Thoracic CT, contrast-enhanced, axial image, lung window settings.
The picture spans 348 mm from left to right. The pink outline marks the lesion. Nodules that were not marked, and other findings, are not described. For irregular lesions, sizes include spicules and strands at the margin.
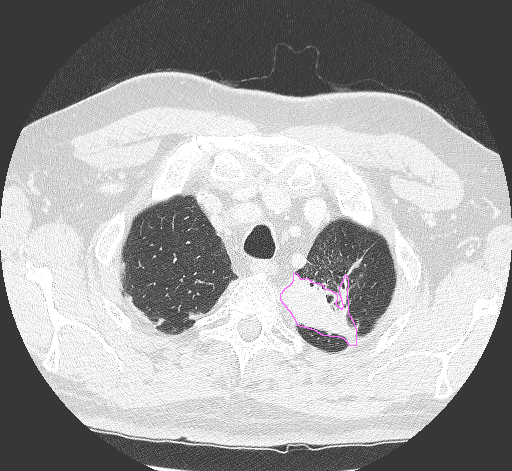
{"findings": "This slice shows a solid mass of about 64 by 46 mm in the upper zone of the left lung."}